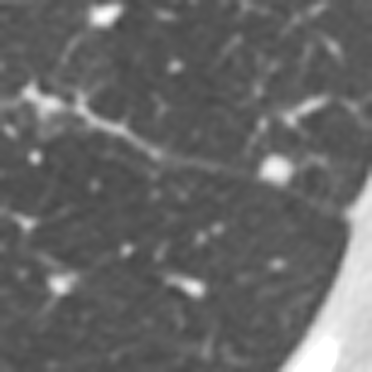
CT of the chest, magnified transverse slice, lung window.
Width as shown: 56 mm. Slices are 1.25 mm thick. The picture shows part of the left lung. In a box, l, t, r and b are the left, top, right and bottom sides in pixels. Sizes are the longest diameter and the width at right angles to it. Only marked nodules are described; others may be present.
FINDINGS: A pulmonary nodule is seen in the left lung, peripheral; it measures about 0.5 x 0.4 cm on this slice. Location on the image: l=261, t=155, r=294, b=187.